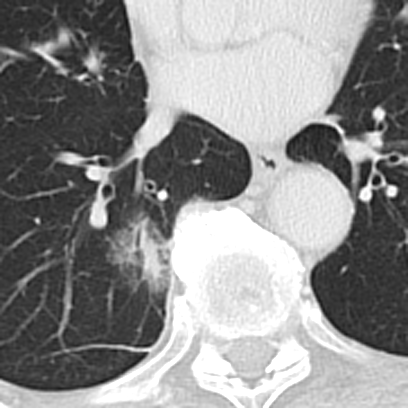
Chest CT, series of four magnified axial images, cranial to caudal, lung window (level -450, width 1500 HU).
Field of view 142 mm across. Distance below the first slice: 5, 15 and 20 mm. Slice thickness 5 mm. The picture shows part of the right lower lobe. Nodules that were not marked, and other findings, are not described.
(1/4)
Pulmonary nodule in the right lower lobe, about 2.7 x 2.2 cm.
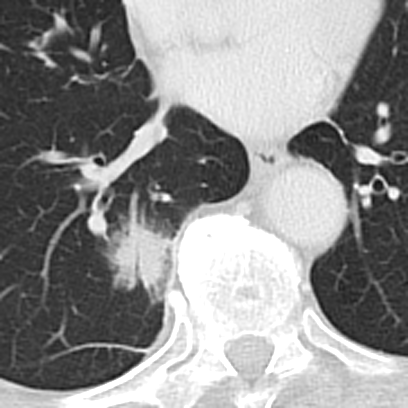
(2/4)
This slice shows a pulmonary nodule of about 3.0 x 2.4 cm in the right lower lobe.
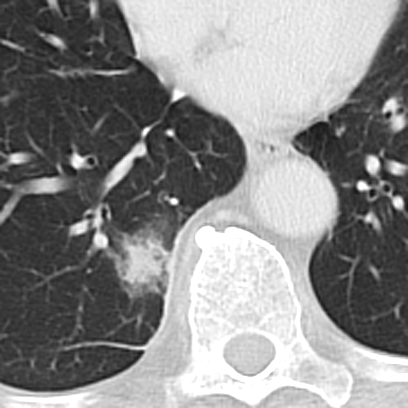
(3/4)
A pulmonary nodule is seen in the right lower lobe; it measures about 2.5 x 1.8 cm on this slice.
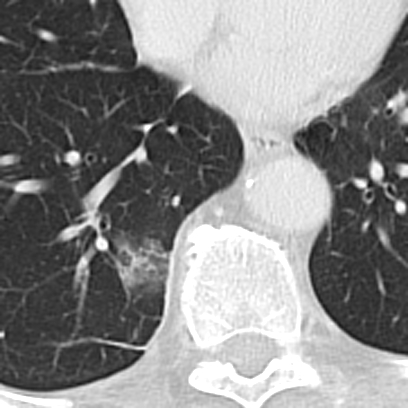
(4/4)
A pulmonary nodule is seen in the right lower lobe; it measures about 2.1 x 1.7 cm on this slice.
Conclusion: Mass in the right lower lobe, up to 3.0 cm on these images.